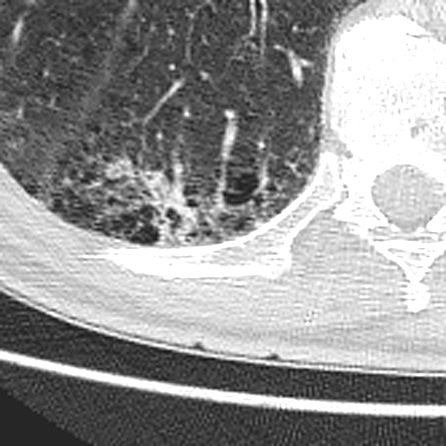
CT of the lungs, magnified transverse slice, lung window (level -500, width 1500 HU).
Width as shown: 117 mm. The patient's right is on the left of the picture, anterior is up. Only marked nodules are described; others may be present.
Findings: A solid nodule is seen in the lung; it measures about 15 x 8 mm on this slice.